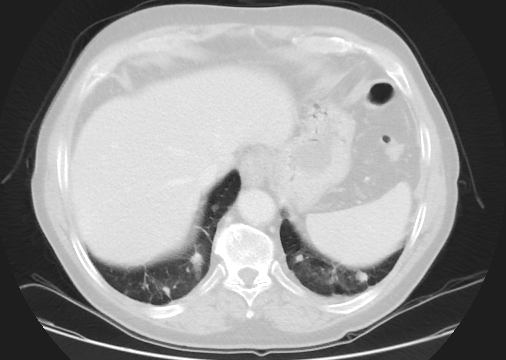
CT of the chest with intravenous contrast, axial slice, lung window settings.
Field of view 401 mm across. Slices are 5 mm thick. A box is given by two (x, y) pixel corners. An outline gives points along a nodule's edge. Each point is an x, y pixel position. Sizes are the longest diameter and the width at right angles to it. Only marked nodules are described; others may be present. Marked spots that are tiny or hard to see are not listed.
Findings: This slice shows at least two nodules. (1) Nodule, 22 x 12 mm, in the lower zone of the right lung, outline (195, 252) (189, 259) (193, 264) (193, 273) (196, 276) (196, 278) (199, 279) (203, 268) (204, 261) (200, 253). (2) Solid lesion, 11 x 9 mm, in the left lower lobe, posteriorly, within (356, 271)-(368, 282).
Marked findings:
Multiple pulmonary nodules in both lungs, up to 22 mm here.